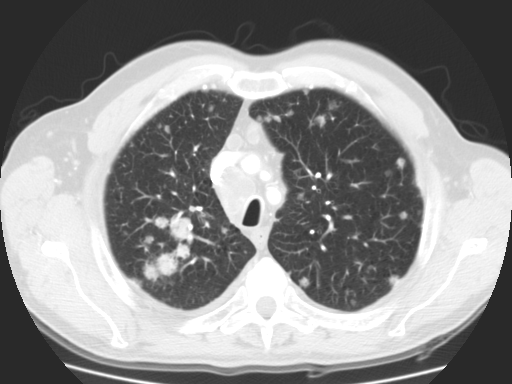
Thoracic CT with intravenous contrast, series of six axial images, cranial to caudal, lung window settings.
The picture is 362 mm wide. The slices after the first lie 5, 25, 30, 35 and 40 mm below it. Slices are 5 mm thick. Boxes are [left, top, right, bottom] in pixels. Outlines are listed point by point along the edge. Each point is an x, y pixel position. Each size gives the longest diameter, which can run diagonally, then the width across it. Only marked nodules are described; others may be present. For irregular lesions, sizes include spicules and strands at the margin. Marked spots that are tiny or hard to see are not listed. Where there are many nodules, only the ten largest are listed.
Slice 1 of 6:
This slice shows many lesions. (1) 3.7 x 1.6 cm irregular mass or group of merging nodules in the right upper zone, posteriorly, close to the pleura, outline 188,247 180,244 176,254 168,252 159,256 157,267 146,265 144,275 154,278 157,269 162,274 174,273 178,267 176,257 186,260. (2) Nodule, 2.6 x 1.7 cm, in the right upper lobe, outline 156,219 157,225 166,229 169,226 170,233 176,239 186,237 190,233 189,219 181,219 176,215 170,223 164,216. (3) 0.6 x 0.4 cm nodule, anteriorly, within [257, 116, 264, 122]. (4) Irregular nodule or cluster of touching nodules, 1.1 x 0.6 cm, anterior, outline 281,121 279,116 274,115 272,117 270,116 266,117 267,121 269,121 272,117 277,122. (5) Nodule, 0.8 x 0.7 cm, in the left upper zone, posteriorly, within [300, 277, 310, 287]. (6) 1.1 x 0.8 cm nodule in the upper zone of the left lung, anteriorly, away from the chest wall, within [314, 113, 327, 127]. (7) 1.0 x 0.6 cm nodule in the left upper zone, anteriorly, within [328, 100, 337, 111]. (8) Nodule, 0.8 x 0.6 cm, in the upper zone of the left lung, posterior, within [390, 276, 400, 285]. (9) 0.8 x 0.6 cm nodule in the left upper zone, close to the pleura, within [398, 158, 405, 168]. (10) 0.7 x 0.6 cm nodule in the left upper zone, close to the pleura, within [400, 211, 408, 220].
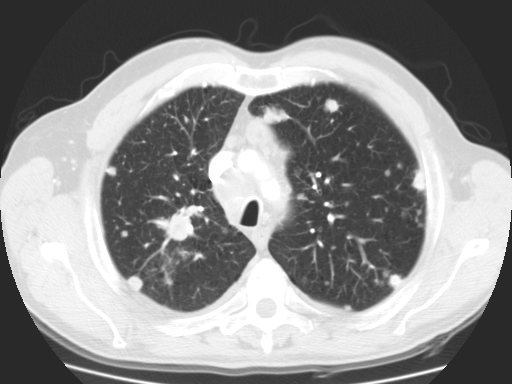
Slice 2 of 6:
This slice shows many lesions. (1) 0.6 x 0.5 cm nodule in the right upper lung, within [109, 168, 116, 176]. (2) 1.2 x 1.1 cm nodule in the right upper zone, posterior, abutting the pleura, outline 134,275 129,278 127,281 127,285 133,291 137,291 141,286 141,280 140,278. (3) Irregular mass or group of merging nodules, 3.1 x 2.0 cm, in the right upper lobe, outline 197,206 190,207 184,214 172,217 169,225 167,219 158,220 158,224 168,229 166,230 169,238 180,241 189,233 189,220 185,215 197,210. (4) 1.8 x 1.4 cm nodule, anterior, outline 266,106 266,114 264,118 264,121 266,123 273,124 288,118 288,116 280,108 270,108. (5) Nodule, 1.0 x 0.8 cm, in the upper zone of the left lung, anterior, within [326, 101, 338, 112]. (6) 0.6 x 0.5 cm nodule in the left upper zone, posteriorly, abutting the pleura, within [344, 306, 352, 311]. (7) Nodule, 0.5 x 0.4 cm, in the left upper lung, surrounded by aerated lung, within [385, 172, 391, 177]. (8) Nodule, 1.0 x 0.8 cm, in the upper zone of the left lung, posteriorly, abutting the pleura, within [390, 274, 401, 287]. (9) 1.5 x 1.0 cm nodule in the upper zone of the left lung, against the costal pleura, within [411, 169, 424, 190]. (10) 1.0 x 0.4 cm irregular nodule or cluster of touching nodules in the upper zone of the left lung, outline 418,210 416,212 417,214 416,222 419,224 419,227 422,227 423,225 418,223 417,217 421,212 420,210.
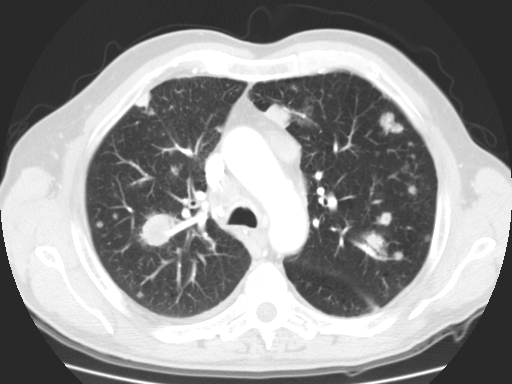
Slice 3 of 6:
This slice shows many nodules. (1) Nodule, 0.5 x 0.3 cm, in the right upper zone, posteriorly, peripheral, at (141, 295). (2) 1.2 x 0.7 cm nodule in the right lung, anterior, abutting the pleura, within [137, 93, 150, 107]. (3) 0.6 x 0.4 cm nodule in the right upper zone, anteriorly, close to the pleura, within [147, 109, 154, 115]. (4) 2.5 x 1.7 cm nodule in the right upper lobe, outline 170,217 156,217 148,222 144,226 143,230 144,239 149,242 158,242 168,236 172,231 172,219. (5) Nodule, 1.8 x 1.3 cm, in the upper zone of the left lung, anterior, abutting the mediastinal or hilar structures, outline 271,106 267,111 267,115 282,127 287,126 290,121 290,116 287,111 281,105 274,104. (6) 1.4 x 1.2 cm nodule in the left lung, outline 371,232 368,235 367,241 376,250 378,250 380,247 382,247 382,236 379,233. (7) Nodule, 1.1 x 0.8 cm, in the upper zone of the left lung, surrounded by aerated lung, within [380, 212, 391, 224]. (8) 1.9 x 1.2 cm cluster of touching nodules or irregular nodule in the left upper zone, anterior, outline 382,114 380,118 380,124 382,126 389,126 390,131 394,133 402,131 402,125 390,125 392,114 389,111. (9) 0.7 x 0.6 cm nodule in the upper zone of the left lung, posterior, within [394, 251, 402, 260]. (10) Nodule, 0.7 x 0.5 cm, in the upper zone of the left lung, within [408, 187, 417, 193].
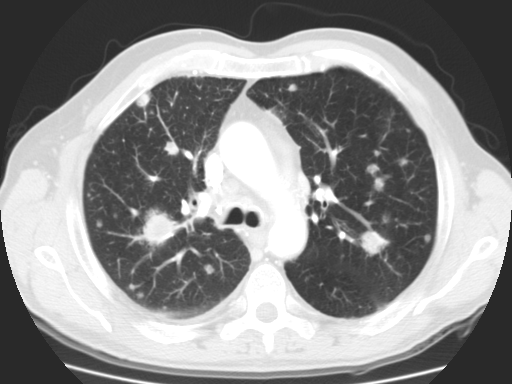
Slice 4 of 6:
Numerous pulmonary nodules are seen on this slice. (1) Nodule, 1.2 x 0.7 cm, in the right lung, anterior, against the costal pleura, within [138, 94, 151, 106]. (2) Nodule, 2.3 x 1.9 cm, in the right upper lobe, outline 165,214 159,214 148,221 145,226 145,232 148,240 156,243 167,238 174,231 171,218. (3) Nodule, 1.0 x 0.7 cm, in the right lung, surrounded by aerated lung, within [167, 143, 177, 154]. (4) 0.7 x 0.6 cm nodule in the right lung, posterior, away from the chest wall, within [205, 264, 213, 273]. (5) 0.8 x 0.7 cm nodule in the left lung, anteriorly, peripheral, within [288, 83, 297, 92]. (6) Nodule, 2.2 x 1.7 cm, in the left lung, away from the chest wall, outline 359,236 359,246 368,255 376,254 385,244 389,242 387,239 380,237 377,233 375,234 364,233 360,234. (7) Nodule, 1.1 x 0.8 cm, in the left lung, surrounded by aerated lung, outline 378,164 370,166 366,171 370,175 376,175 377,173 380,172 380,167. (8) Nodule, 0.8 x 0.7 cm, in the left lung, surrounded by aerated lung, within [376, 180, 384, 190]. (9) Nodule, 0.5 x 0.5 cm, in the left lung, surrounded by aerated lung, within [400, 159, 407, 166]. (10) 0.5 x 0.4 cm nodule in the left lung, peripheral, at (426, 238).
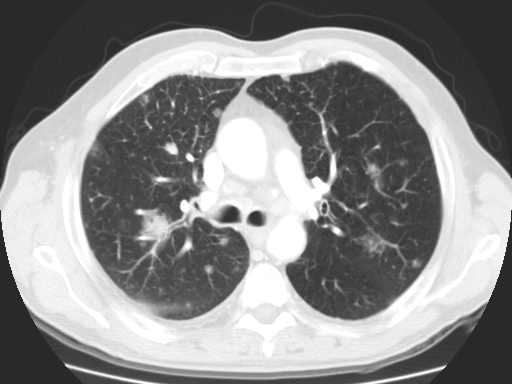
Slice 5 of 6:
Ten nodules are seen on this slice. (1) Nodule, 0.6 x 0.6 cm, in the right lung, anteriorly, within [141, 96, 148, 103]. (2) Nodule, 2.2 x 2.0 cm, in the right upper lobe, outline 145,211 144,225 141,233 150,236 152,238 159,238 165,234 168,229 165,219 161,216 158,216 152,211. (3) Nodule, 1.2 x 0.8 cm, in the right lung, surrounded by aerated lung, outline 166,146 166,148 173,154 180,155 180,149 174,142 171,142. (4) 0.6 x 0.6 cm nodule in the right lung, posteriorly, away from the chest wall, within [206, 265, 213, 272]. (5) Nodule, 0.8 x 0.6 cm, in the right lung, anteriorly, within [214, 108, 221, 118]. (6) Nodule, 0.6 x 0.6 cm, in the right lung, within [220, 238, 228, 246]. (7) Nodule, 1.7 x 1.2 cm, in the left lung, outline 363,237 362,245 368,253 379,254 383,250 383,245 373,237 369,236. (8) Nodule, 1.3 x 1.0 cm, in the left lung, surrounded by aerated lung, outline 369,164 367,166 367,172 369,176 373,180 378,180 382,175 382,171 378,166. (9) 0.5 x 0.4 cm nodule in the left lung, away from the chest wall, within [400, 161, 406, 165]. (10) 0.9 x 0.7 cm nodule in the left lung, posteriorly, subpleural, within [411, 258, 421, 267].
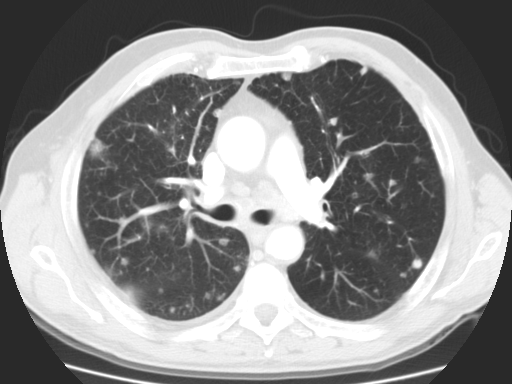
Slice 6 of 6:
This slice shows many nodules. (1) Nodule, 1.3 x 1.1 cm, in the right mid zone, in contact with the chest wall pleura, outline 104,143 96,141 89,147 89,152 93,155 93,157 97,157 104,153 105,151. (2) 0.7 x 0.6 cm nodule in the right lung, posterior, within [120, 257, 129, 266]. (3) 0.7 x 0.4 cm nodule in the right lung, anterior, within [215, 109, 222, 117]. (4) Nodule, 0.6 x 0.5 cm, in the right mid zone, posteriorly, abutting the mediastinal or hilar structures, within [216, 295, 224, 302]. (5) Nodule, 0.8 x 0.7 cm, in the right lung, away from the chest wall, within [219, 239, 229, 247]. (6) Nodule, 0.6 x 0.5 cm, in the left lung, anterior, within [283, 73, 290, 80]. (7) Nodule, 0.8 x 0.5 cm, in the left mid lung, anterior, abutting the pleura, within [361, 67, 369, 75]. (8) 0.7 x 0.5 cm nodule in the left lung, within [365, 175, 374, 181]. (9) 0.7 x 0.6 cm nodule in the left lung, within [368, 251, 377, 258]. (10) Nodule, 0.8 x 0.7 cm, in the left lung, posteriorly, subpleural, within [413, 258, 421, 268].
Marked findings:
These slices show multiple lesions in both lungs.